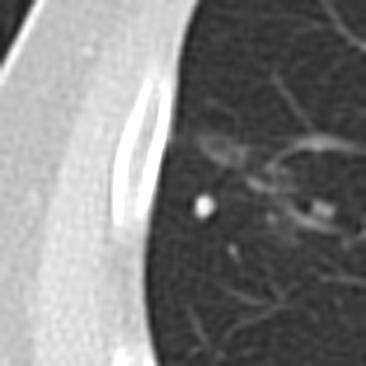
CT of the lungs, targeted axial slice, lung window (level -500, width 1500 HU).
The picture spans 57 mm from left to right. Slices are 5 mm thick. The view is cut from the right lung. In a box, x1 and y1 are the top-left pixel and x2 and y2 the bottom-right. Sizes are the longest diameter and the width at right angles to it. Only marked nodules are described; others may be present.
Description: This slice shows a pulmonary nodule of about 5 mm in the right lung, peripheral. Location on the image: x1=192 y1=197 x2=220 y2=222.
Impression: Right lung: pulmonary nodule, mean diameter 5 mm.